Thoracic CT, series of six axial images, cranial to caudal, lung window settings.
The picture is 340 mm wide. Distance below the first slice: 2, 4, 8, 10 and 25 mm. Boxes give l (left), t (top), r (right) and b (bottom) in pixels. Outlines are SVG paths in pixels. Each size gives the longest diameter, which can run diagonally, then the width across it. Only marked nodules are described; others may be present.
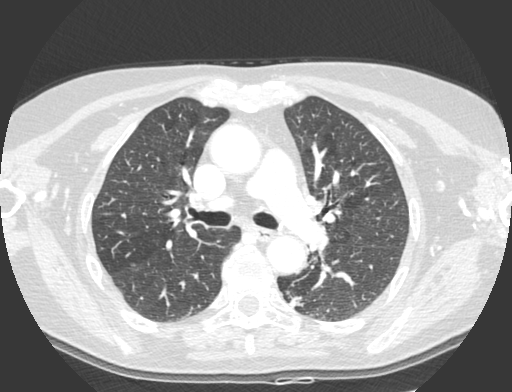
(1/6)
Solid pulmonary nodule in the left lung, posterior, about 0.9 x 0.8 cm. Position: l=289, t=297, r=302, b=309.
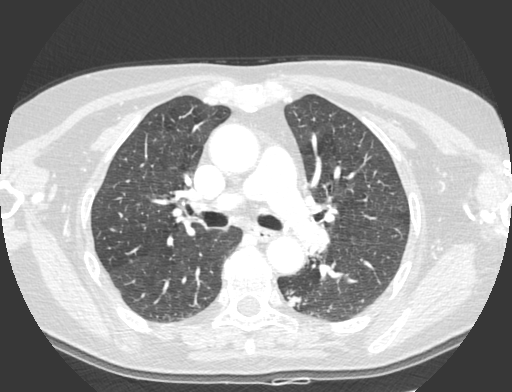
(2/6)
This slice shows a solid pulmonary nodule of about 1.0 x 0.8 cm in the left lung, posteriorly. Its bounding box is l=288, t=296, r=301, b=307.
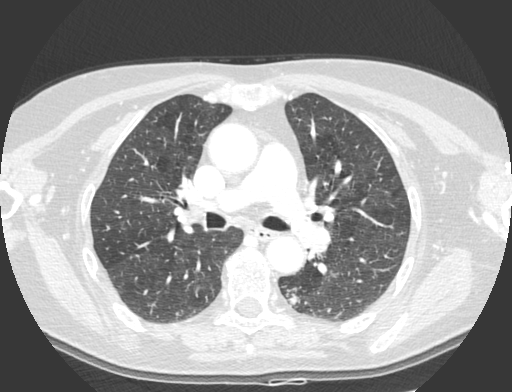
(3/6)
A solid pulmonary nodule is seen in the left lung, posteriorly; it measures about 0.9 x 0.8 cm on this slice. Position: l=288, t=294, r=300, b=306.
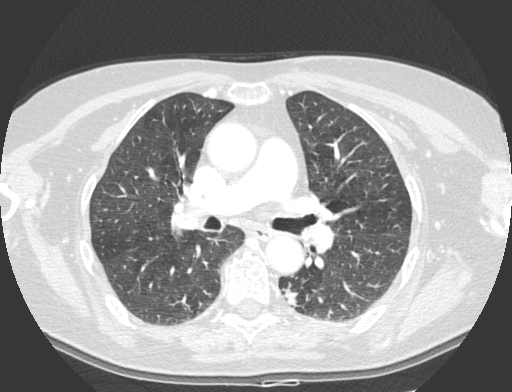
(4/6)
There is an irregular solid pulmonary nodule in the left lung, posteriorly, measuring about 1.3 x 1.1 cm. It is dense throughout, with no ground-glass part. Its outline runs through M285 290L284 296L287 300V303L293 306L296 305L297 301L295 298L299 295V292Z.
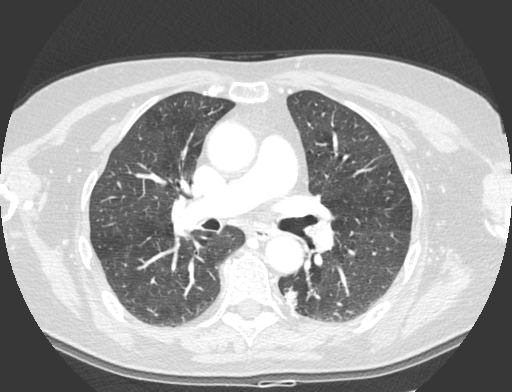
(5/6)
This slice shows a solid pulmonary nodule of about 1.5 x 1.0 cm in the left lung, posteriorly. Position: l=285, t=289, r=298, b=310.
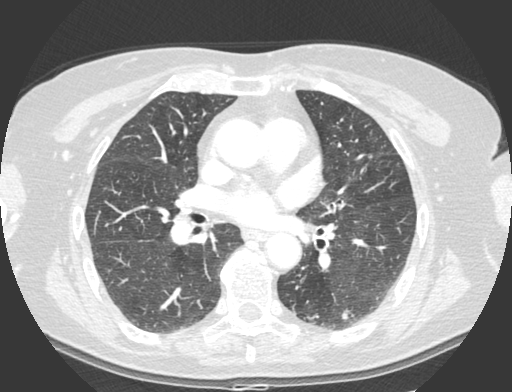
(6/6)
This slice shows a pulmonary nodule of about 0.6 x 0.5 cm in the left lung, posterior, subpleural. Its bounding box is l=341, t=313, r=348, b=320.
Conclusion: These slices show multiple nodules in the left lung.